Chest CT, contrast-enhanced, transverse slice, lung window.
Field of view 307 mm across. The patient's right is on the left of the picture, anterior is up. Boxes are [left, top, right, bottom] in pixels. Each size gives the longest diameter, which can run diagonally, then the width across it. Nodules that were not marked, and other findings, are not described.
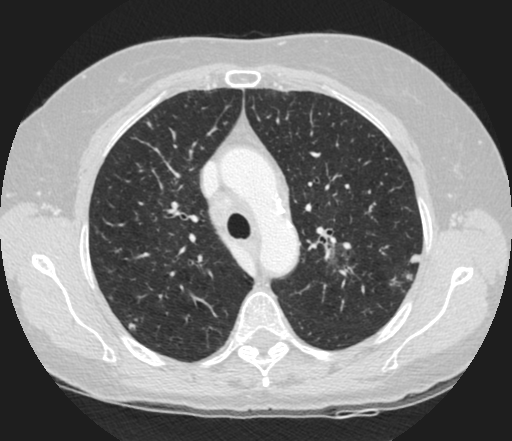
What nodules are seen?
This slice shows two pulmonary nodules. (1) 4 mm pulmonary nodule in the right upper lung, posteriorly, within [128, 323, 135, 327]. (2) 8 by 6 mm solid pulmonary nodule in the upper zone of the left lung, posterior, within [410, 254, 420, 263].